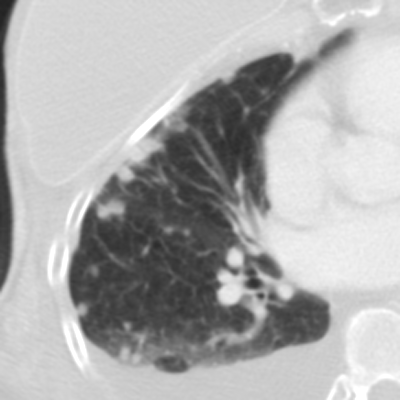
Thoracic CT, axial slice, magnified, lung window (level -450, width 1500 HU).
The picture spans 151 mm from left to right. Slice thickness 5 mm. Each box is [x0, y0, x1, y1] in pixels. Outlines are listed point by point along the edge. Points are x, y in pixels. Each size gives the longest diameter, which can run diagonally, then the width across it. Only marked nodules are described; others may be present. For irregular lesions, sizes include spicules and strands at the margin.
On this image: This slice shows at least six lesions. (1) Nodule, 7 by 4 mm, in contact with the chest wall pleura, within [77, 300, 87, 317]. (2) 5 by 3 mm nodule, subpleural, within [92, 263, 98, 276]. (3) 13 by 7 mm solid lesion, within [97, 198, 126, 222]. (4) 11 by 6 mm irregular nodule or cluster of touching nodules, abutting the pleura, outline 120,346 116,355 138,364 142,362 139,351 136,350 131,355 127,345. (5) 41 by 11 mm elongated, band-like lesion, outline 191,100 125,158 116,174 119,181 131,182 139,163 164,151 166,146 157,131 186,131 192,111. (6) Nodule, 15 by 7 mm, outline 325,42 293,51 289,54 290,59 294,63 313,61.
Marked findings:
Multiple pulmonary lesions, up to 41 mm here.